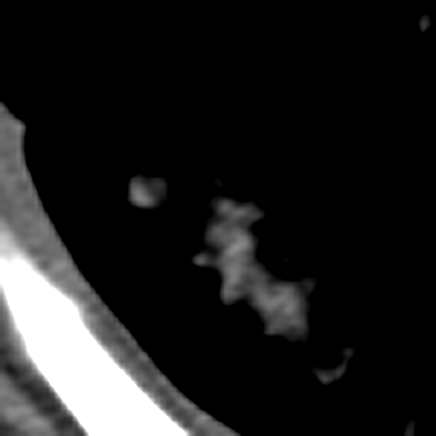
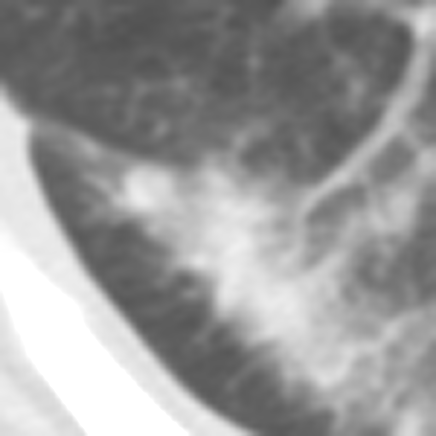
Chest CT, enlarged axial slice, shown in a soft-tissue window and a lung window.
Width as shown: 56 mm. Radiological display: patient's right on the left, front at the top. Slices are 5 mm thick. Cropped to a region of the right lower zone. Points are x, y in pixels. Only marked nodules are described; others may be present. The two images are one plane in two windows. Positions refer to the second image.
FINDINGS: A solid lung nodule is seen in the lower zone of the right lung, peripheral; it measures about 7 mm on this slice. It is dense throughout, with no ground-glass part. It lies at (152, 189).
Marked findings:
Right lower zone: solid lung nodule, mean diameter 7 mm.